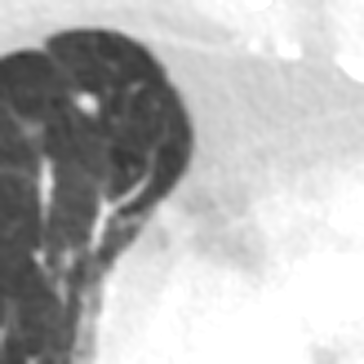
CT of the lungs, magnified transverse slice, lung window settings.
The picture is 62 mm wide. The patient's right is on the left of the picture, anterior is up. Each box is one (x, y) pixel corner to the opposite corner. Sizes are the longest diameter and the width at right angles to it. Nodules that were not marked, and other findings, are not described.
FINDINGS: There is a nodule in the lung, measuring about 5 by 3 mm. Position: (80, 93) to (101, 114).